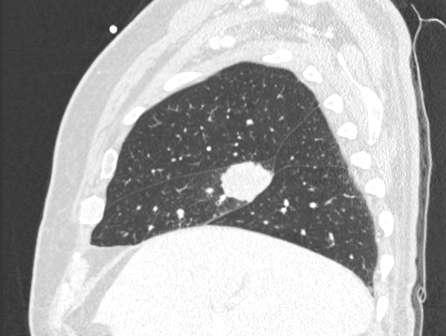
CT of the lungs, sagittal reformat, lung window settings.
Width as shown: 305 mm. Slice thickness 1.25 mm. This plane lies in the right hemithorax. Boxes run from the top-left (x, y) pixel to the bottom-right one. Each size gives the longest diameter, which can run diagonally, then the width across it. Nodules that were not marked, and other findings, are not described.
This plane shows a solid mass of about 3.4 x 2.8 cm in the right mid lung. It is of uniform soft-tissue density and hides the vessels within it. Position: (222, 161) to (271, 201).